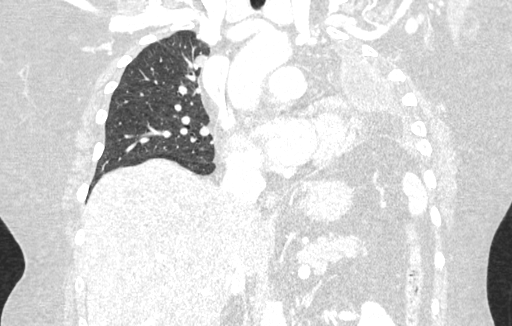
Thoracic CT, coronal reformat, lung window (level -550, width 1400 HU).
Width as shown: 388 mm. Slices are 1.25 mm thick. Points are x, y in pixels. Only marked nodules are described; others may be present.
Description: There is an ovoid solid nodule in the lung, measuring about 1.1 x 0.8 cm. It is dense throughout, with no ground-glass part. Location on the image: (201, 59).